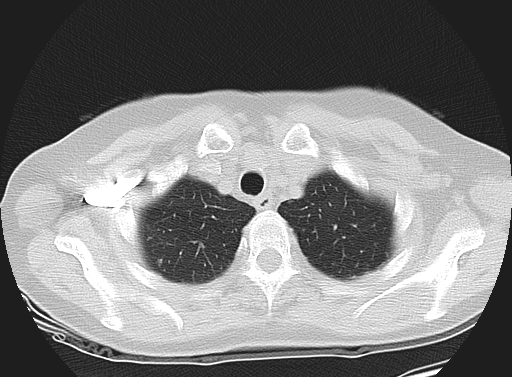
CT of the lungs, transverse slice, lung window settings.
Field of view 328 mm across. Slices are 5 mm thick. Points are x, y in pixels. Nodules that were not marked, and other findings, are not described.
- Findings: There is a nodule in the right upper lung, posterior, close to the pleura, measuring about 0.4 x 0.3 cm.
- Position: (160, 261).